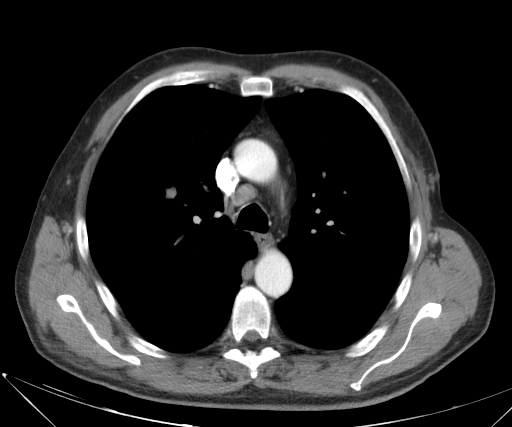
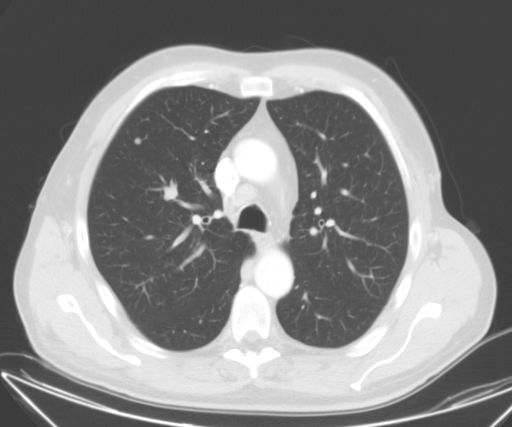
Thoracic CT, axial slice, shown in a soft-tissue window and a lung window.
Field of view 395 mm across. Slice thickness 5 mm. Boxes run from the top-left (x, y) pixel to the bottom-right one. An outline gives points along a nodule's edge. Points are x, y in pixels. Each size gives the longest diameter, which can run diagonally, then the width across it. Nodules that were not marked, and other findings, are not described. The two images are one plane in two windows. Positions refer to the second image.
Two nodules are seen on this slice. (1) 0.7 x 0.6 cm nodule in the right upper zone, anterior, within (134, 137) to (141, 145). (2) Nodule, 1.8 x 1.3 cm, in the right upper lobe, away from the chest wall, outline 171,179 170,185 168,187 164,186 163,197 164,200 172,200 177,196 178,184 176,182 175,184 173,182 174,180.